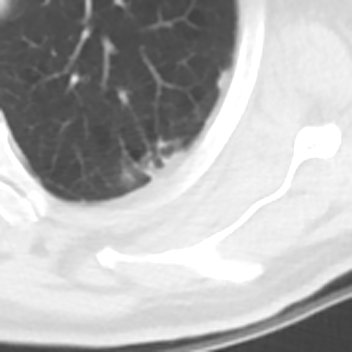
CT of the lungs, series of three enlarged axial images, cranial to caudal, lung window.
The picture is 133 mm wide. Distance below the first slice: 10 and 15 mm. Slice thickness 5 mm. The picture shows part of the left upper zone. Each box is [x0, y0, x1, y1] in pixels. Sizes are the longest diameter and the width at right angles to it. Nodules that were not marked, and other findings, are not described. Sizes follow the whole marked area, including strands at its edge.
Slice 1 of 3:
Two nodules are seen on this slice. (1) 18 by 13 mm lung mass in the left upper lung, within [136, 140, 182, 177]. (2) 7 by 3 mm solid nodule in the left lung, in contact with the chest wall pleura, within [219, 71, 229, 88].
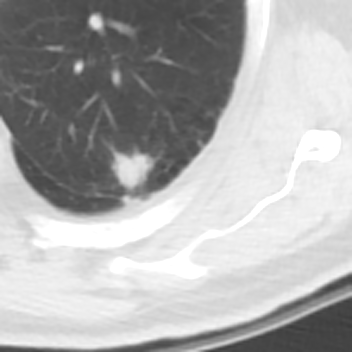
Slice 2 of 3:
There is a lung mass in the upper zone of the left lung, measuring about 22 by 16 mm. It lies within [112, 152, 155, 206].
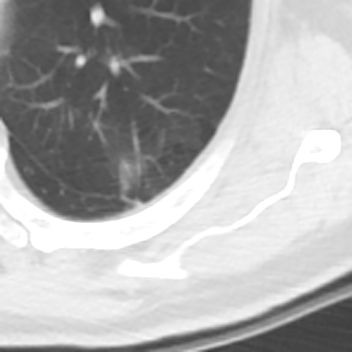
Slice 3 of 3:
A lung mass is seen in the upper zone of the left lung; it measures about 18 by 12 mm on this slice. Its bounding box is [119, 159, 153, 196].
Conclusion: Two nodules are seen on these slices in the left lung.